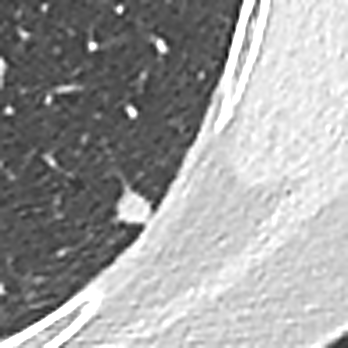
Thoracic CT, targeted transverse slice, lung window settings.
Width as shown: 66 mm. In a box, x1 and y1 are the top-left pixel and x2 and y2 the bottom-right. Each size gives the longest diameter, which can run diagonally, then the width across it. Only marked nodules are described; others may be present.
There is a solid nodule in the lung, against the costal pleura, measuring about 6 mm. Position: x1=118 y1=192 x2=150 y2=221.